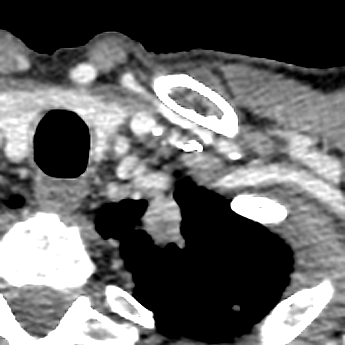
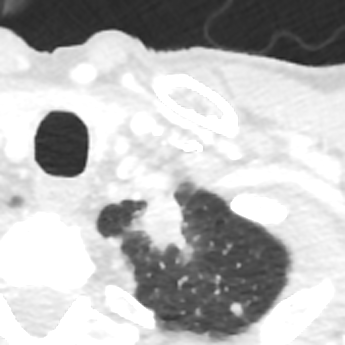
Thoracic CT, magnified transverse slice, mediastinal window, then lung window.
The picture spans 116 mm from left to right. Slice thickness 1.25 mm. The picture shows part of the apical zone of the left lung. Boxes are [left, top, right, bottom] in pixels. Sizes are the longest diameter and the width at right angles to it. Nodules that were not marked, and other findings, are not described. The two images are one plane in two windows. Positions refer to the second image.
- Findings: Two nodules are seen on this slice. (1) Solid lung nodule, 21 by 20 mm, in the left apical lung, against the mediastinum or hilum, within [131, 196, 187, 252]. (2) 5 mm lung nodule in the left lung, within [231, 304, 242, 317].
- Impression: Two pulmonary nodules, the largest 21 mm on this slice.